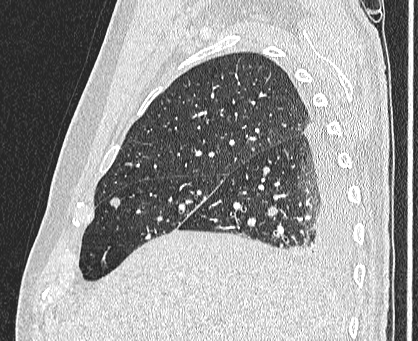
CT of the chest, sagittal reconstruction, lung window.
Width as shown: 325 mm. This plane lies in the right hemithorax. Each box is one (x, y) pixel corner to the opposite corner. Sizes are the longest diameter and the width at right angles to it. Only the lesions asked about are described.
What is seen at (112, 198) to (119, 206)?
Solid lung nodule in the right lung, anteriorly, about 7 mm.